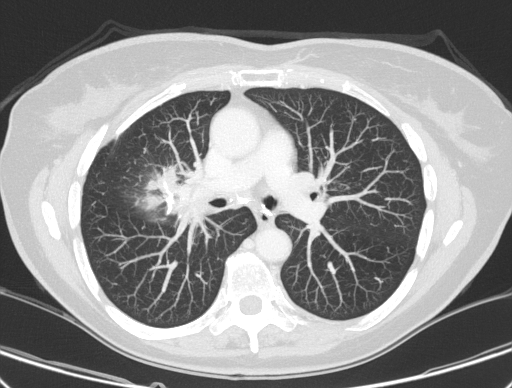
Chest CT, contrast-enhanced, 11 mm axial MIP, lung window.
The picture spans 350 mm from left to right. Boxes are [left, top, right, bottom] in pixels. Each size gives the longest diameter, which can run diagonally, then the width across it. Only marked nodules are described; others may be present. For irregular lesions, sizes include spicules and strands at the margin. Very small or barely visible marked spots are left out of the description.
- Findings: A solid mass is seen in the mid zone of the right lung; it measures about 4.9 x 3.6 cm on this projection.
- Position: Its bounding box is [141, 163, 193, 234].
- Impression: Solid mass in the mid zone of the right lung, 4.9 cm.